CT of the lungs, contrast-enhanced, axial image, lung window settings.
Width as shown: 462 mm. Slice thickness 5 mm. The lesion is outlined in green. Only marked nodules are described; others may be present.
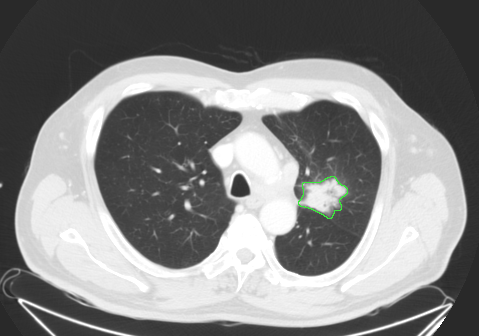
- Findings: This slice shows a lobulated or irregular solid mass of about 48 x 39 mm in the left upper lobe, surrounded by aerated lung.
- Impression: 48 mm solid mass in the left upper lobe.